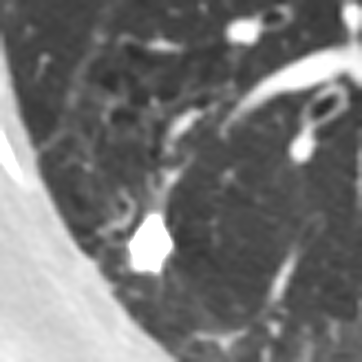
CT of the chest, magnified axial slice, lung window (level -550, width 1400 HU).
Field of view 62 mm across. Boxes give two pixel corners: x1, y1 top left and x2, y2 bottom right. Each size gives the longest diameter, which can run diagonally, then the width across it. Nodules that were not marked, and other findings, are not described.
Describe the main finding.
There is a nodule in the lung, measuring about 11 by 9 mm.
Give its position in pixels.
Position: x1=124 y1=216 x2=176 y2=277.